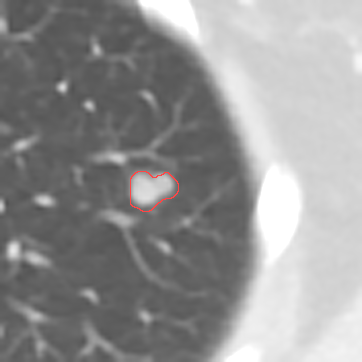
Chest CT, enlarged transverse slice, lung window.
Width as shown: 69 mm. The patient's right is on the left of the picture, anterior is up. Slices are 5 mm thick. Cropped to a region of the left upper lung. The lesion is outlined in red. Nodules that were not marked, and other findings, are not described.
- Findings: Lung nodule in the upper zone of the left lung, about 9 x 7 mm.